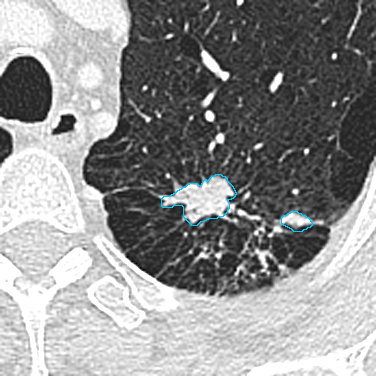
CT of the lungs, targeted transverse slice, lung window settings.
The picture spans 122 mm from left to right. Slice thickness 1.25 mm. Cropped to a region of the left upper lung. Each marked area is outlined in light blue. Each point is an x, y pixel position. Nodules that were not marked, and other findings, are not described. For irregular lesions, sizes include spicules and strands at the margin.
Description: There are two pulmonary nodules on this slice. (1) Solid nodule, 24 x 14 mm, in the upper zone of the left lung, at (209, 201). (2) Solid nodule, 9 x 5 mm, in the left upper zone, at (297, 222).
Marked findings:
Multiple pulmonary nodules, up to 24 mm here.